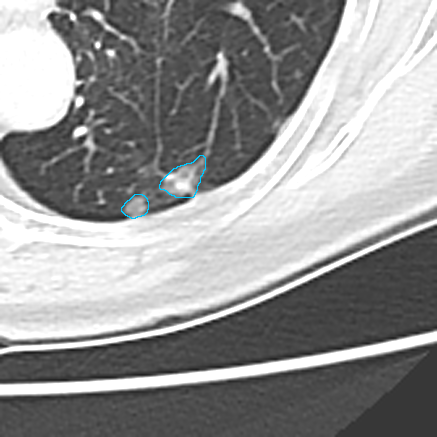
Thoracic CT, targeted transverse slice, lung window settings.
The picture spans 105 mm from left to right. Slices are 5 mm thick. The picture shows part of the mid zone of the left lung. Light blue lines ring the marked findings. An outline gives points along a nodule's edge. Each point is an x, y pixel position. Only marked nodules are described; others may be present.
Findings: This slice shows two pulmonary nodules. (1) Nodule, 6 x 4 mm, in the left lung, in contact with the chest wall pleura, outline 143,197 135,196 123,210 132,216 143,213 146,208. (2) Solid nodule, 12 x 8 mm, in the left mid zone, outline 203,158 174,170 161,187 176,195 192,195.
Summary: Two pulmonary nodules, the largest 12 mm on this slice.